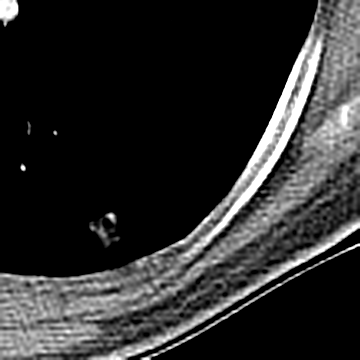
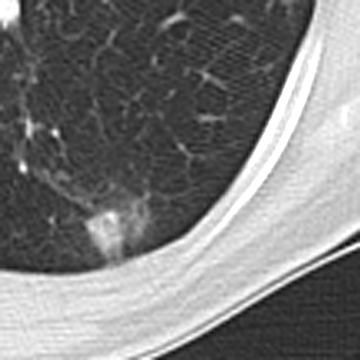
Thoracic CT, enlarged axial image, mediastinal window, then lung window.
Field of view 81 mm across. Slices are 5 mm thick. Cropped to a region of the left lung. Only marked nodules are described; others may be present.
On this image: An oval lung nodule is seen in the left lung; it measures about 16 by 12 mm on this slice.
IMPRESSION: 16 mm lung nodule in the left lung.